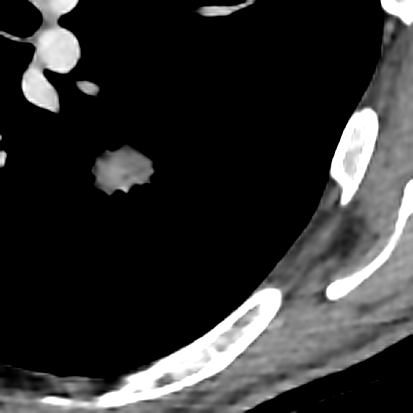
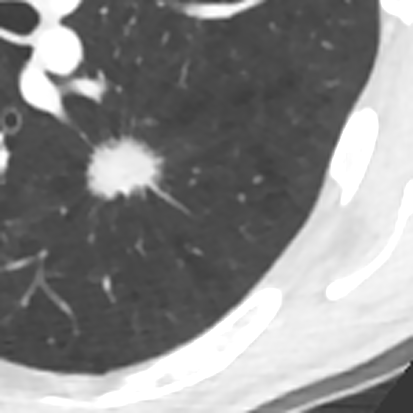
Thoracic CT, multiplanar views of a pulmonary nodule.
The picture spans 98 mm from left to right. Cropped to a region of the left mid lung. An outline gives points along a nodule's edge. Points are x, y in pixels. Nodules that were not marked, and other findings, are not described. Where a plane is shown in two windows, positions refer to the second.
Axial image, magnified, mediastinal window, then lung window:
This slice shows a solid pulmonary nodule of about 20 x 16 mm in the left mid lung, away from the chest wall. Its outline runs through 161,152 139,138 127,135 105,138 85,162 85,184 91,196 110,203 155,189 164,172.
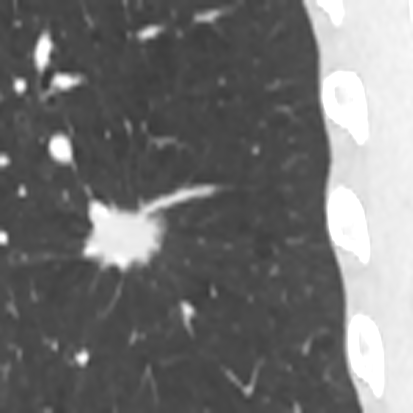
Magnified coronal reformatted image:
About 20 x 16 mm here. Its outline runs through 91,224 87,248 95,253 104,269 112,264 146,269 161,251 166,232 162,212 109,212 102,222.
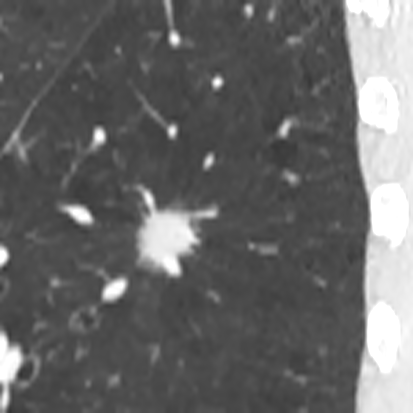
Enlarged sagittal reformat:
The pulmonary nodule measures about 17 x 14 mm here. Its edge follows 135,231 136,259 153,269 160,269 169,259 185,258 201,246 200,226 185,212 148,212.
Impression: Solid pulmonary nodule in the left mid zone. It measures 20 x 16 mm on its widest slice and 14 mm from top to bottom, volume about 2.3 mL.